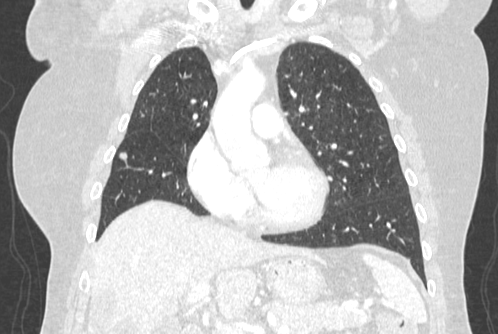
Thoracic CT, coronal reformatted image, lung window.
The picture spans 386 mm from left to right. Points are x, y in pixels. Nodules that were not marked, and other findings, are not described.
FINDINGS: Nodule in the right mid zone, about 6 mm. Location on the image: (123, 154).